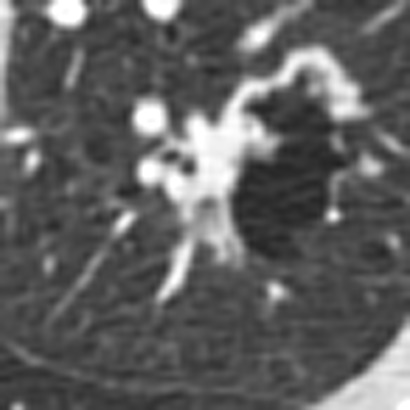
CT of the lungs, magnified axial image, lung window settings.
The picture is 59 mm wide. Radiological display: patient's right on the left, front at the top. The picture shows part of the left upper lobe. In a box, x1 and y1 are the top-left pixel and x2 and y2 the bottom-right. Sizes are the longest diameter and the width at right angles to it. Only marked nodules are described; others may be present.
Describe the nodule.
A solid nodule is seen in the left upper lobe, away from the chest wall; it measures about 13 x 7 mm on this slice.
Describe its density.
It is dense throughout, with no ground-glass part.
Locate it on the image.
Position: x1=197 y1=115 x2=250 y2=199.